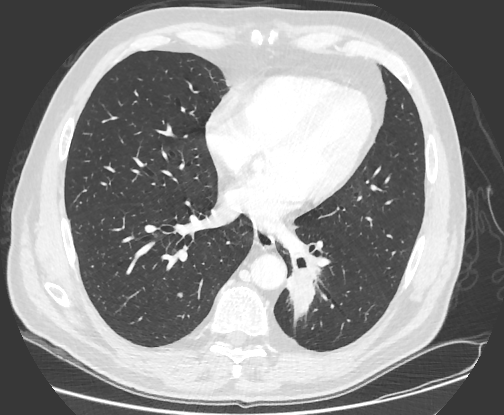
Chest CT, contrast-enhanced, whole-chest slice followed by magnified views.
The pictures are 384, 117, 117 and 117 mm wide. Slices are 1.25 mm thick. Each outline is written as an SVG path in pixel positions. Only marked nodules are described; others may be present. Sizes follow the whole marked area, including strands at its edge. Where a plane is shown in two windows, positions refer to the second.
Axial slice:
A solid lung mass is seen in the left lower lobe, posteriorly; it measures about 4.3 x 2.4 cm on this slice. Outline: M317 267L301 268L287 281L290 294L295 304V318H298V314L306 310L309 303L314 298L312 281L315 279Z.
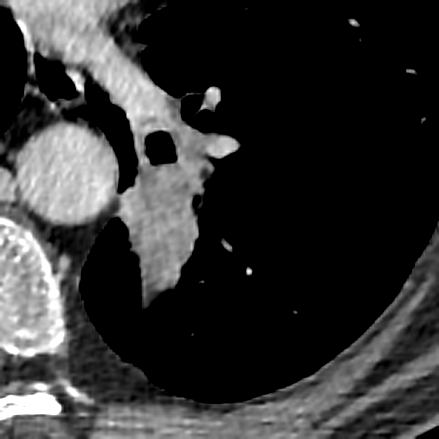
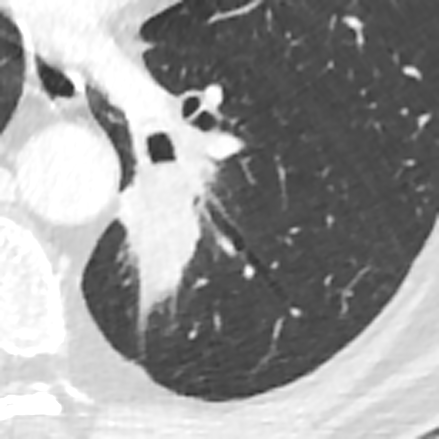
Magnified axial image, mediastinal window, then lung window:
The lung mass measures about 4.3 x 2.4 cm here. It is dense throughout, with no ground-glass part. On the soft-tissue window it remains visible, about 60 HU. Outline: M207 161L160 163L120 200L128 236L143 268L144 307L153 305L155 293L175 284L199 247L193 201L201 195Z.
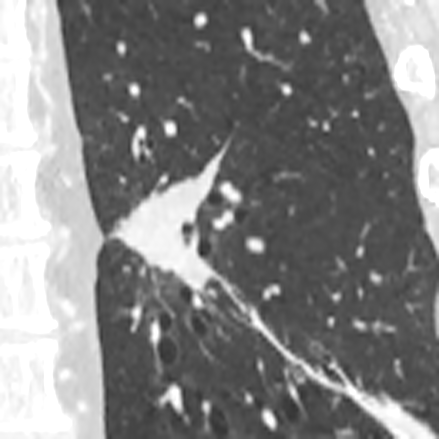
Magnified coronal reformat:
It measures about 3.5 x 2.3 cm on this plane. Its edge follows M215 159L208 173L155 192L135 211L128 231L130 245L154 265H168L197 287L209 267L184 245L181 221L198 217Z.
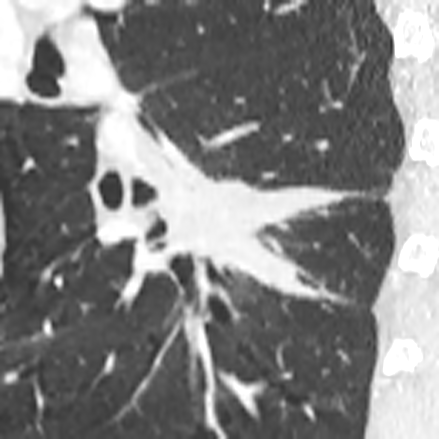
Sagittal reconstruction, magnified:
It measures about 4.7 x 3.3 cm on this plane. Its outline runs through M164 201L163 217L181 251H199L215 265H239L309 293L296 267L279 261L258 236L266 224L336 195L207 182Z.
Impression: Solid lung mass in the left lower lobe. It has a volume of about 12 mL and a craniocaudal extent of 44 mm. A lung mass over 3 cm is treated as cancer until proven otherwise and usually needs PET/CT and tissue sampling.